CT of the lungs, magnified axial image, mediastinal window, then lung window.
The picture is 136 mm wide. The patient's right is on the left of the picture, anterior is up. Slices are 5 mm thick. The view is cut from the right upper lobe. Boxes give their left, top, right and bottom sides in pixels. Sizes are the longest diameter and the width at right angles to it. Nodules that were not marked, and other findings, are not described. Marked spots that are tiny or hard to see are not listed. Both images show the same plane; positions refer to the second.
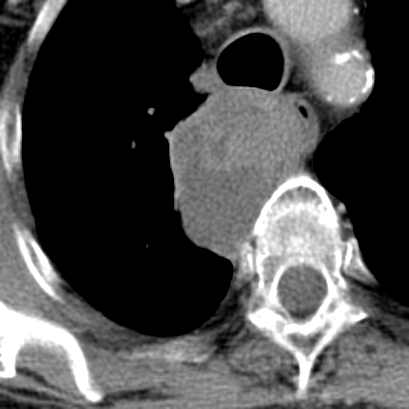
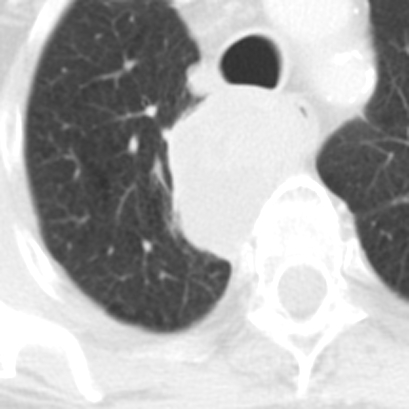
Description: There is a solid mass in the right upper lobe, abutting the mediastinal or hilar structures, measuring about 5.8 x 4.6 cm. It is of uniform soft-tissue density and hides the vessels within it. On the soft-tissue window it remains visible, about 40 HU. Its bounding box is left=167, top=93, right=309, bottom=260.
IMPRESSION: 5.8 cm solid mass in the right upper lobe.